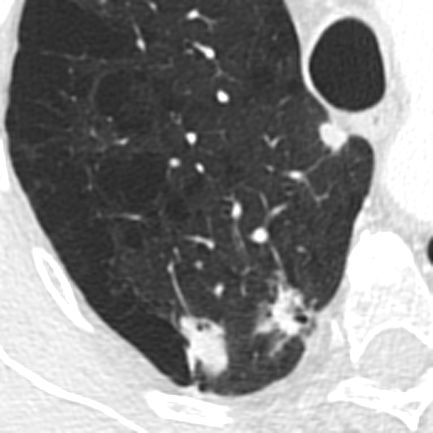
CT of the chest, series of five magnified axial images, cranial to caudal, lung window.
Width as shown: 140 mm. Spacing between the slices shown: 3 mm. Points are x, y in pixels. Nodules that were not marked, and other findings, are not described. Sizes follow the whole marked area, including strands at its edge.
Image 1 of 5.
This slice shows at least three nodules. (1) 2.2 x 1.3 cm solid nodule, peripheral, at (207, 342). (2) 2.0 x 1.6 cm irregular nodule or cluster of touching nodules, at (288, 300). (3) Solid nodule, 1.0 x 0.8 cm, at (336, 137).
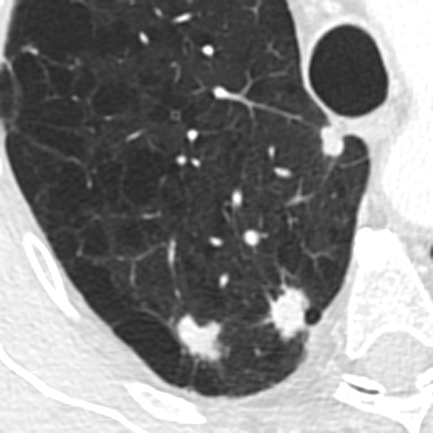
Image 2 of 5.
There are three pulmonary nodules on this slice. (1) 1.8 x 1.5 cm solid nodule, peripheral, at (204, 343). (2) 1.8 x 1.4 cm solid nodule, at (288, 313). (3) Solid nodule, 1.0 x 0.8 cm, at (333, 141).
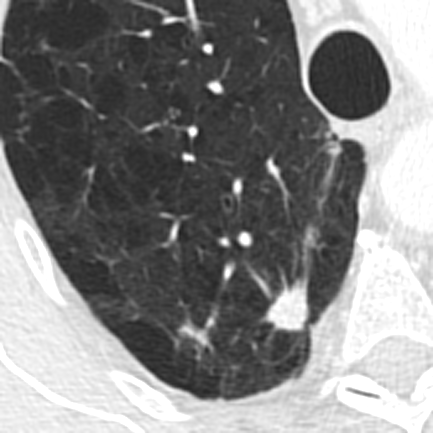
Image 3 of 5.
Two nodules are seen on this slice. (1) Solid nodule, 1.1 x 0.5 cm, at (199, 335). (2) 2.0 x 1.3 cm solid nodule, at (290, 313).
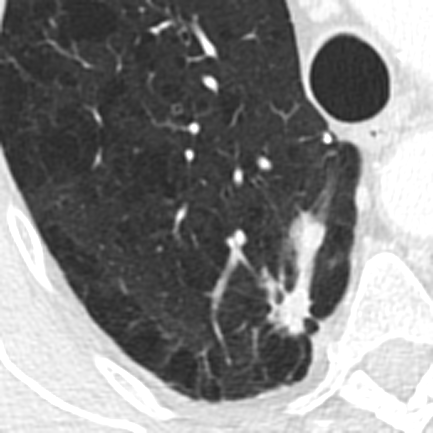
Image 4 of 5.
An irregular mass or group of merging nodules is seen in the lung; it measures about 4.2 x 1.6 cm on this slice.
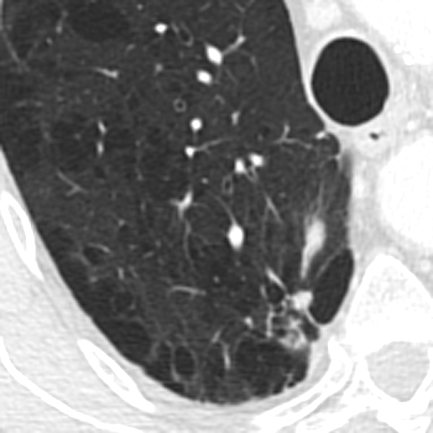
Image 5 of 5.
There is an elongated opacity in the lung, measuring about 2.1 x 0.7 cm.
Conclusion: Multiple pulmonary lesions.